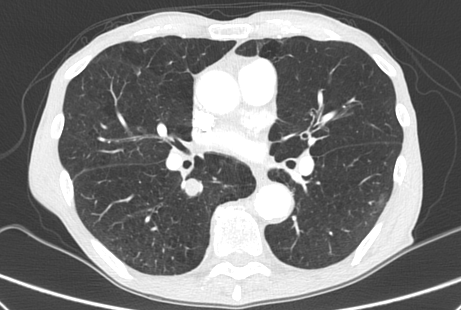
Chest CT with intravenous contrast, series of seven axial images, cranial to caudal, lung window (level -600, width 1500 HU).
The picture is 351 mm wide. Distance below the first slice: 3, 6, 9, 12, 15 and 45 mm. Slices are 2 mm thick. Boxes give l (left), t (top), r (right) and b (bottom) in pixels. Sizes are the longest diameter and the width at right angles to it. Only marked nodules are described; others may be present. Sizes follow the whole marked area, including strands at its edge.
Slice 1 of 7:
Solid nodule in the right lung, about 13 by 10 mm. It is larger on the slices below. Location on the image: l=186, t=179, r=199, b=195.
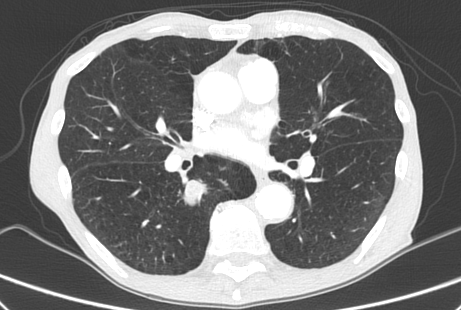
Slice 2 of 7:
Solid nodule in the right lung, about 18 by 15 mm. Position: l=186, t=181, r=205, b=203.
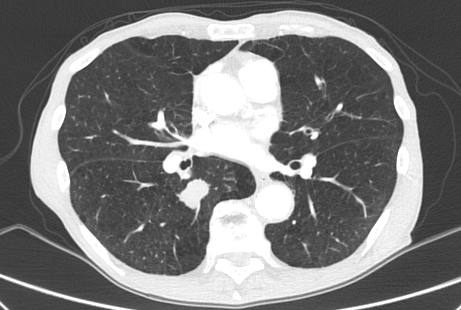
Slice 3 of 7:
This slice shows a lobulated or irregular solid nodule of about 25 by 22 mm in the right lung. It is dense throughout, with no ground-glass part. Location on the image: l=178, t=180, r=207, b=212.
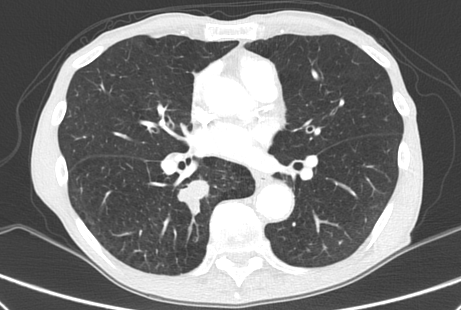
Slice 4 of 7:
Lobulated or irregular solid nodule in the right lung, about 26 by 21 mm. Position: l=178, t=180, r=208, b=213.
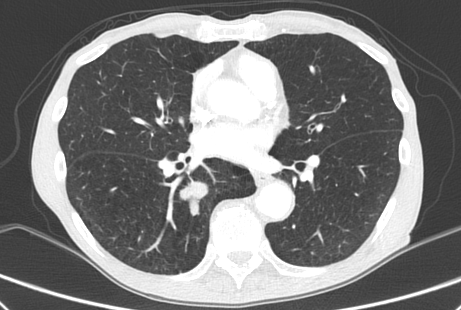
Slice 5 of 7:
This slice shows a solid nodule of about 27 by 22 mm in the right lung. Its bounding box is l=180, t=181, r=208, b=216.
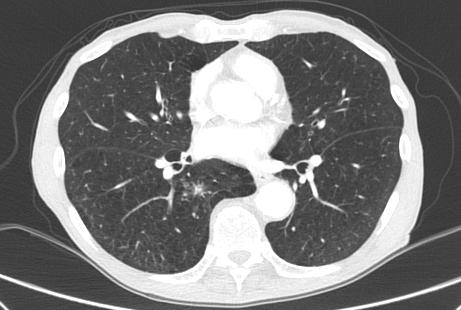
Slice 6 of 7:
Solid nodule in the right lung, about 11 by 10 mm. This slice passes near its lower edge. It lies within l=194, t=183, r=204, b=196.
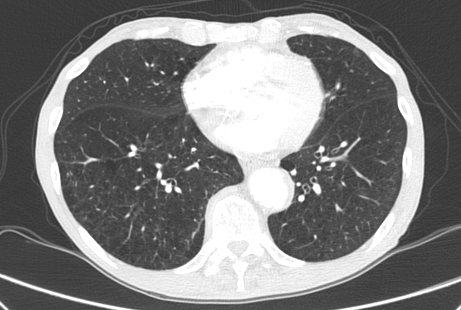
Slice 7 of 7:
No marked nodule on this slice.
Impression: Solid nodule in the right lung. It has a volume of about 4.2 mL and a craniocaudal extent of 20 mm.